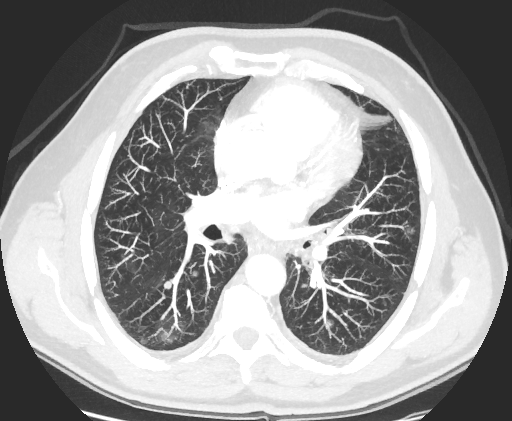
CT of the chest, contrast-enhanced, axial maximum intensity projection, 11 mm slab, lung window.
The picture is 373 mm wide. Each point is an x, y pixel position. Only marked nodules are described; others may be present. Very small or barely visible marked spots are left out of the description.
- Findings: At least three nodules are seen on this projection. (1) Solid nodule, 7 mm, in the right mid zone, posterior, at (168, 285). (2) 4 mm nodule in the left mid lung, posteriorly, at (305, 285). (3) Nodule, 7 by 5 mm, in the left mid lung, posterior, at (331, 324).
- Impression: Multiple pulmonary nodules in both lungs, up to 7 mm here.